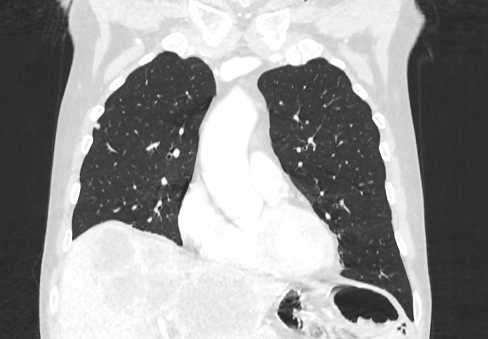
CT of the lungs, contrast-enhanced, coronal reformat, lung window (level -550, width 1400 HU).
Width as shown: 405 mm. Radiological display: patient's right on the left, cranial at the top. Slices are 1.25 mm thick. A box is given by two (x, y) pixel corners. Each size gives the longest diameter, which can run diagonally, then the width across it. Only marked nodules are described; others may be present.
There is a pulmonary nodule in the right upper lobe, measuring about 6 mm. Its bounding box is (94, 122)-(100, 129).